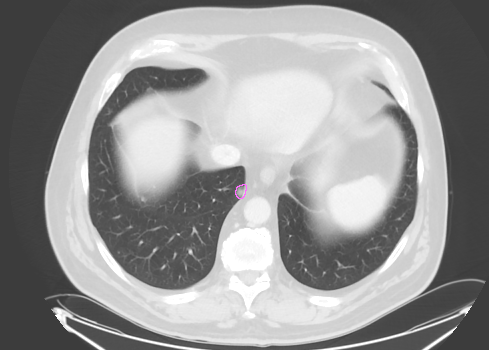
Chest CT, contrast-enhanced, transverse slice, lung window settings.
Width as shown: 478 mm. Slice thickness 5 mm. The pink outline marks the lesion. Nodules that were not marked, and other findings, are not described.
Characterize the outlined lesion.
This slice shows a solid nodule of about 13 by 9 mm in the lung.